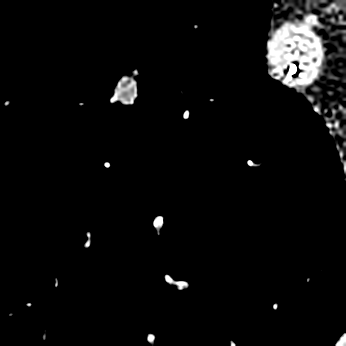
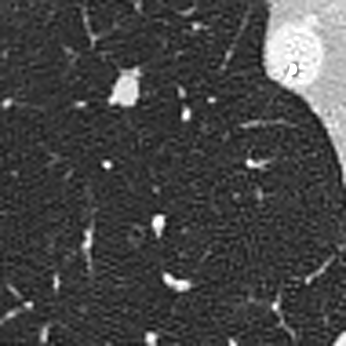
Thoracic CT, multiplanar views of a nodule.
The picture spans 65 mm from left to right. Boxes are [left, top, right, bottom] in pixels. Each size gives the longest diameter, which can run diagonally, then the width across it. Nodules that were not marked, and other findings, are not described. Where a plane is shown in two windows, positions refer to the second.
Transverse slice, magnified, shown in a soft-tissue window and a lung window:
A solid nodule is seen in the lung, surrounded by aerated lung; it measures about 0.7 x 0.6 cm on this slice. It is dense throughout, with no ground-glass part. Its bounding box is [117, 73, 141, 108].
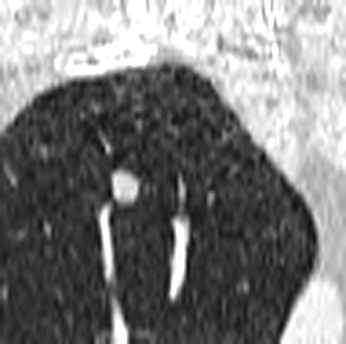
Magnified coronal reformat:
This plane shows a solid nodule of about 0.7 x 0.5 cm in the lung. Position: [114, 172, 139, 204].
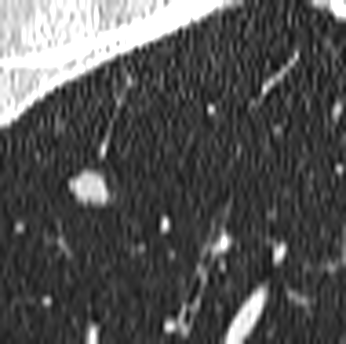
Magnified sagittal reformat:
A solid nodule is seen in the lung; it measures about 0.8 x 0.7 cm on this plane. Location on the image: [74, 172, 106, 204].
Summary: Solid nodule in the lung. It is 0.7 x 0.6 cm at its widest and spans 6 mm craniocaudally.